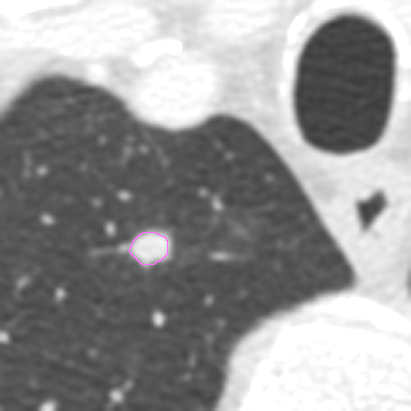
Chest CT, targeted axial image, lung window settings.
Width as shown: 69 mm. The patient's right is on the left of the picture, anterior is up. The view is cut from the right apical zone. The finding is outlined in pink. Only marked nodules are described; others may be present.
Findings: There is a solid nodule in the right apical zone, away from the chest wall, measuring about 6 mm. It is dense throughout, with no ground-glass part.